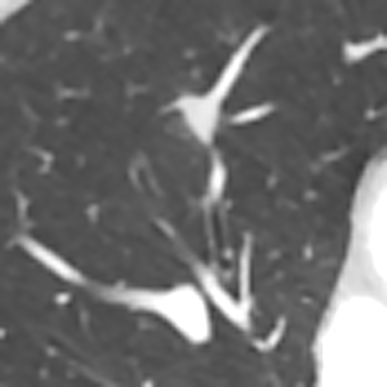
CT of the lungs, three enlarged axial slices from top to bottom, lung window.
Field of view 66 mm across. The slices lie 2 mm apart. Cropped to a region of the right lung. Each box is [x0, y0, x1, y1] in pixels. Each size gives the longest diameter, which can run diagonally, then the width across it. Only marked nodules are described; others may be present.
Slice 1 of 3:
There is a solid nodule in the right lung, surrounded by aerated lung, measuring about 9 by 6 mm. Location on the image: [178, 98, 220, 146].
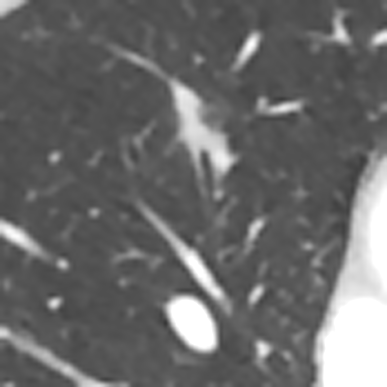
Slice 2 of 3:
There is a solid nodule in the right lung, away from the chest wall, measuring about 8 by 6 mm. It lies within [182, 113, 226, 155].
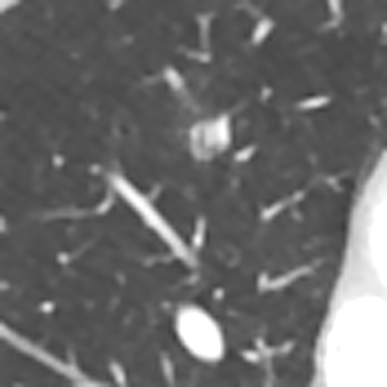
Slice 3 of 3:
There is a solid nodule in the right lung, measuring about 6 mm. It lies within [191, 122, 213, 159].
Summary: Solid nodule in the right lung. It has a volume of about 260 mm³ and a craniocaudal extent of 8 mm.